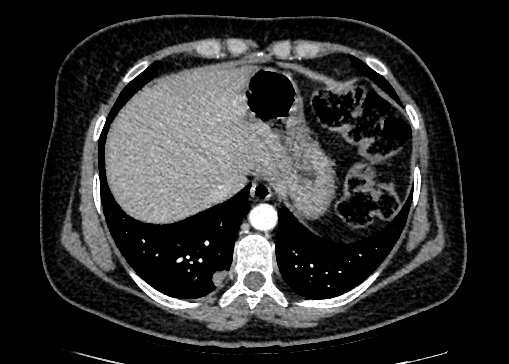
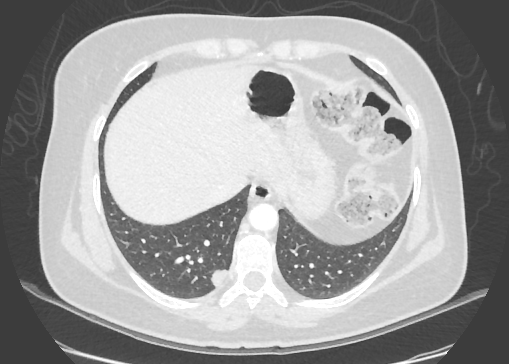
Chest CT, axial slice, mediastinal window, then lung window.
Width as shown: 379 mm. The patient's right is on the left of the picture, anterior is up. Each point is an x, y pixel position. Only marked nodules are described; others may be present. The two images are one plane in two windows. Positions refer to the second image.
{"findings": "This slice shows a solid nodule of about 15 x 10 mm in the right lower lobe, posterior.", "appearance": "It is of uniform soft-tissue density and hides the vessels within it.", "position": "It lies at (218, 277).", "impression": "Right lower lobe: solid nodule, 15 mm."}